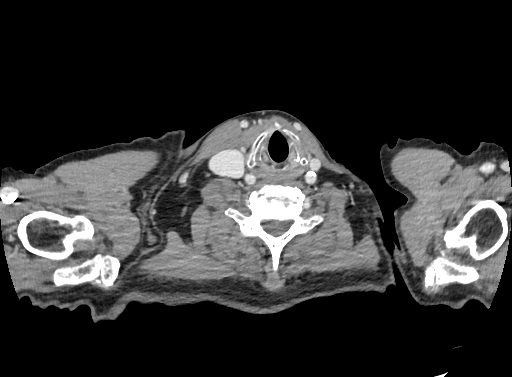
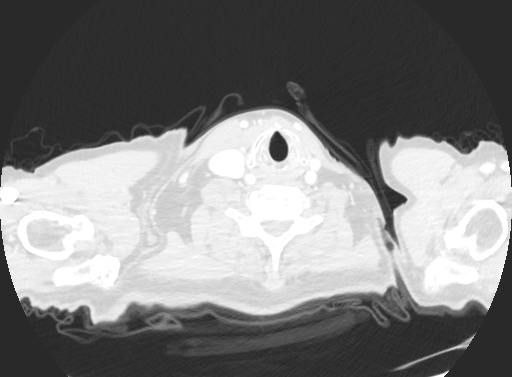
Thoracic CT, contrast-enhanced, transverse slice, mediastinal window, then lung window.
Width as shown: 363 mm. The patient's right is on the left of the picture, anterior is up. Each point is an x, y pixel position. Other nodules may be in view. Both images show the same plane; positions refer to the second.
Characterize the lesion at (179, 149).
Solid lesion in the right apical zone, against the costal pleura, about 24 by 16 mm. It is dense throughout, with no ground-glass part.